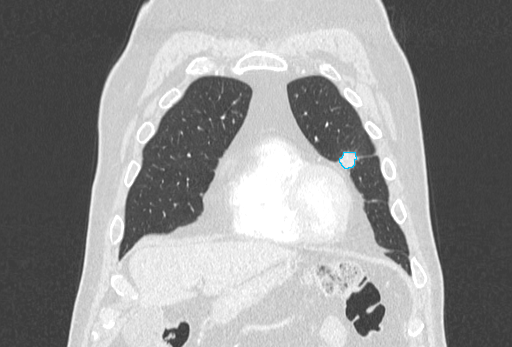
CT of the lungs with intravenous contrast, coronal reformatted image, lung window.
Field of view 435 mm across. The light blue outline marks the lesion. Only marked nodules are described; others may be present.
{"findings": "Solid pulmonary nodule in the left mid lung, about 1.5 x 1.2 cm.", "impression": "Mid zone of the left lung: solid pulmonary nodule, 1.5 cm."}